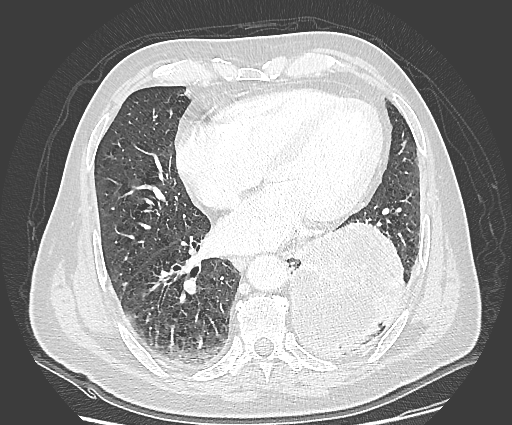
CT of the chest, contrast-enhanced, series of four axial images, cranial to caudal, lung window (level -600, width 1600 HU).
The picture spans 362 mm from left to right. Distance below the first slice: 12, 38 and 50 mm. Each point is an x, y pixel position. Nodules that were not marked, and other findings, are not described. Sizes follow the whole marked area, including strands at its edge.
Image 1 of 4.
There is a solid mass in the left lung, posterior, measuring about 98 by 78 mm. It is of uniform soft-tissue density and hides the vessels within it. It lies at (346, 284).
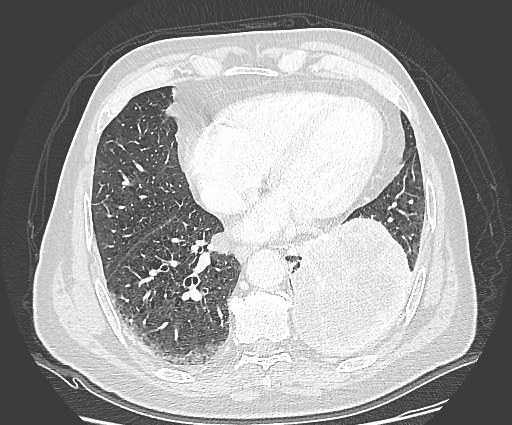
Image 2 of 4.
About 99 by 81 mm here. Location on the image: (352, 280).
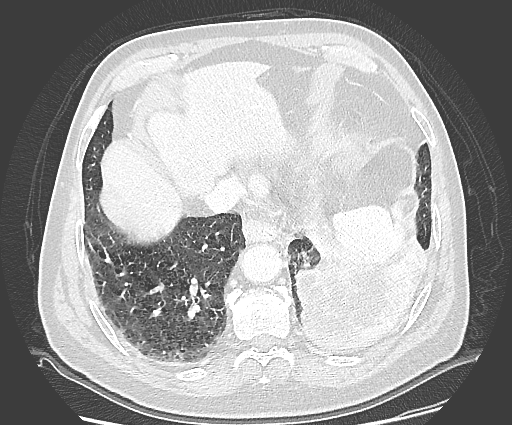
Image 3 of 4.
The mass measures about 101 by 75 mm here. Position: (341, 304).
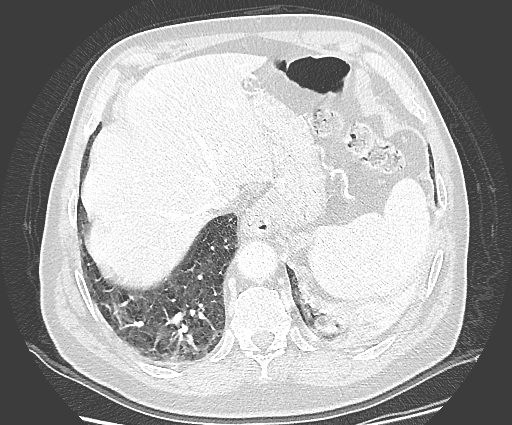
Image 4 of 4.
The mass measures about 77 by 45 mm here. It lies at (356, 324).
IMPRESSION: Solid mass in the left lung, up to 101 mm on these images.